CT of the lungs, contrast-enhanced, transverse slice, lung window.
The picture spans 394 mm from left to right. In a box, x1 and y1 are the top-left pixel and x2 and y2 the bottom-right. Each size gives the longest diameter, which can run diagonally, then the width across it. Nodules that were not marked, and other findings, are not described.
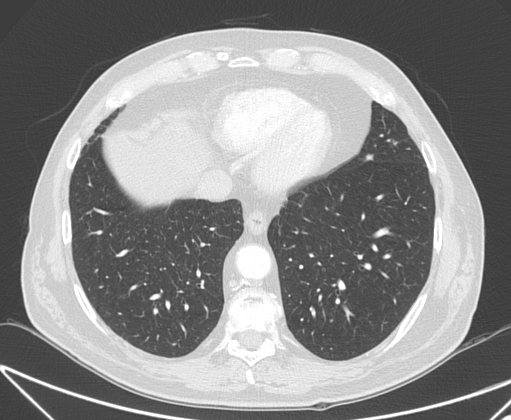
Description: Subsolid nodule in the left lower zone, anteriorly, about 6 mm. Location on the image: x1=367 y1=154 x2=373 y2=159.
Conclusion: Left lower zone: subsolid nodule, mean diameter 5 mm.